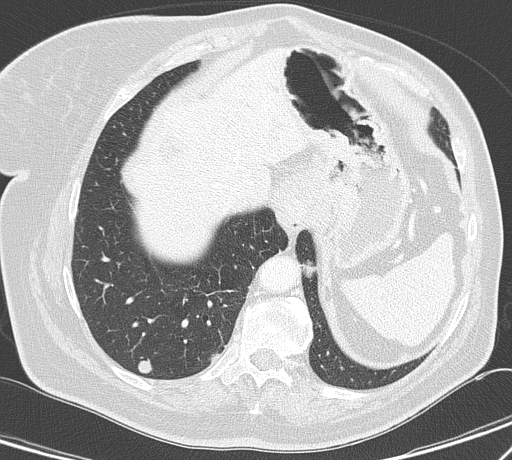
Thoracic CT, contrast-enhanced, whole-chest slice followed by magnified views.
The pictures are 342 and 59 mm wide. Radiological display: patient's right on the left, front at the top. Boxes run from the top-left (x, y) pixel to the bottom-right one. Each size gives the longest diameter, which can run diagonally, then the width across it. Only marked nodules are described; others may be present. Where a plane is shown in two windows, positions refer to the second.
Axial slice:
Two nodules are seen on this slice. (1) 1.1 x 1.1 cm solid nodule in the right lower lobe, posterior, within (138, 361) to (153, 374). (2) 1.3 x 1.0 cm solid nodule in the left lower lobe, within (302, 259) to (315, 278).
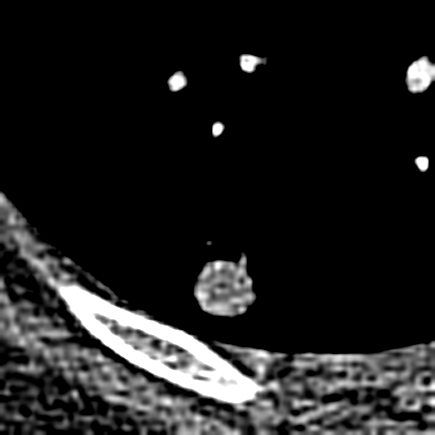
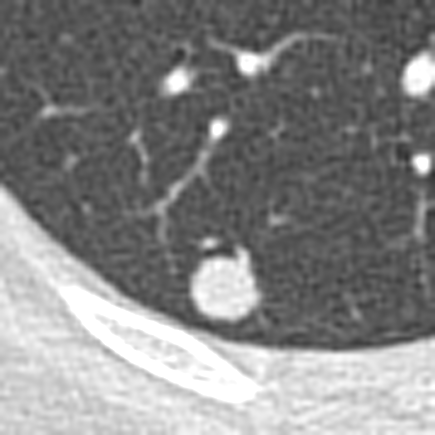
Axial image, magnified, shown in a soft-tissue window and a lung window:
Solid nodule in the lung, about 1.1 x 1.1 cm. It lies within (191, 259) to (266, 326).
Impression: Multiple pulmonary nodules in both lungs.